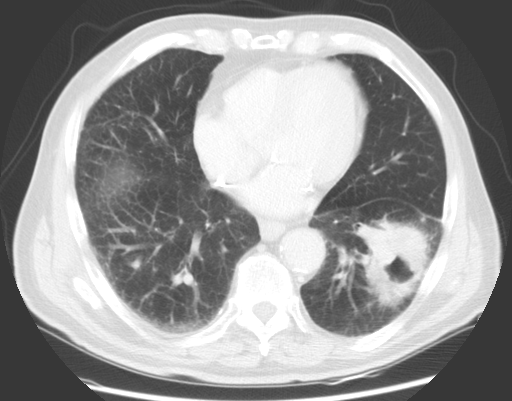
Chest CT, whole-chest slice followed by magnified views.
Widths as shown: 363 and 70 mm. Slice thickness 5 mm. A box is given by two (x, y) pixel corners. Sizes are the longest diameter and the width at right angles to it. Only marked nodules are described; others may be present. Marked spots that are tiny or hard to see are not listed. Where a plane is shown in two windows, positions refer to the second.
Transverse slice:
Two lesions are seen on this slice. (1) Cavitating mass, 67 by 47 mm, in the left basal lung, posterior, within (367, 215)-(429, 308). (2) Pulmonary nodule, 5 mm, in the left lower lung, peripheral, within (420, 217)-(426, 223).
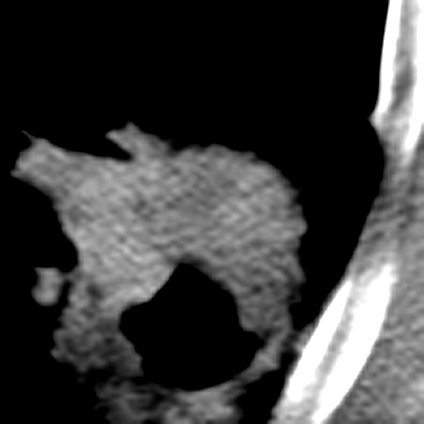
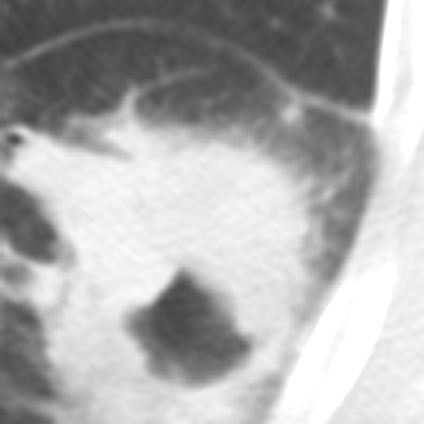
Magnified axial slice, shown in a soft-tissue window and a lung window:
This slice shows a pulmonary nodule of about 5 mm in the lower zone of the left lung, close to the pleura. Distance to the pleura is about 10 mm. Location on the image: (278, 103)-(307, 130).
Summary: Two lesions are seen on these slices in the left lung.